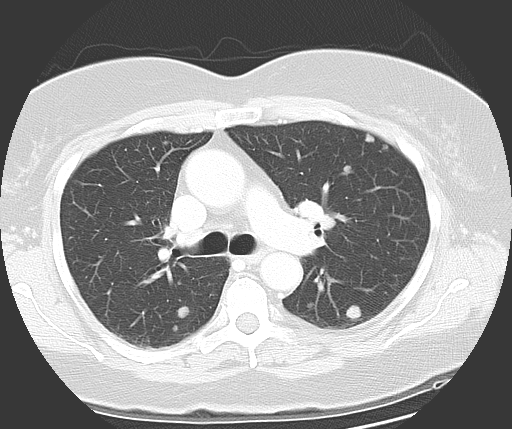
CT of the chest with intravenous contrast, transverse slice, lung window.
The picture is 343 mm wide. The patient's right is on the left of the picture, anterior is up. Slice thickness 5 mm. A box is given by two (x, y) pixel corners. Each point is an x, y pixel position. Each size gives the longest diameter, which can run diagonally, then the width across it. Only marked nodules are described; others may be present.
Eight nodules are seen on this slice. (1) Nodule, 4 mm, in the right lung, anterior, subpleural, at (166, 143). (2) Nodule, 4 mm, in the right lung, posterior, peripheral, at (175, 327). (3) 8 x 6 mm nodule in the right lung, posteriorly, within (179, 307)-(189, 318). (4) 5 x 3 mm nodule in the left lung, posteriorly, within (307, 303)-(314, 307). (5) Nodule, 8 x 6 mm, in the left lung, anterior, surrounded by aerated lung, within (343, 166)-(351, 177). (6) Solid nodule, 11 x 10 mm, in the left lung, posterior, close to the pleura, within (344, 305)-(360, 319). (7) 6 mm nodule in the left lung, anterior, in contact with the chest wall pleura, within (366, 135)-(374, 142). (8) 5 mm nodule in the left lung, anteriorly, abutting the pleura, within (381, 144)-(388, 149).